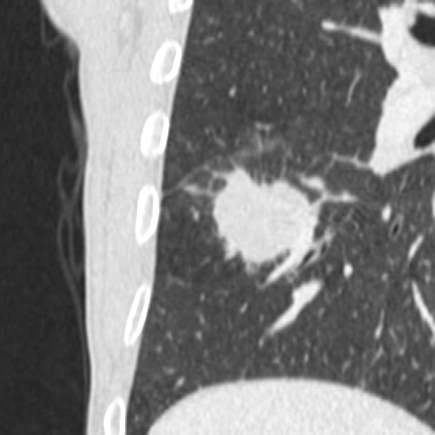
Chest CT, magnified coronal reformat, lung window (level -500, width 1500 HU).
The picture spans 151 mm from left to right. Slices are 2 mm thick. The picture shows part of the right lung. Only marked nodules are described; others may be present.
- Findings: This plane shows a solid lung mass of about 39 x 32 mm in the right lung.
- Appearance: It is dense throughout, with no ground-glass part.
- Impression: Right lung: solid lung mass, 39 mm.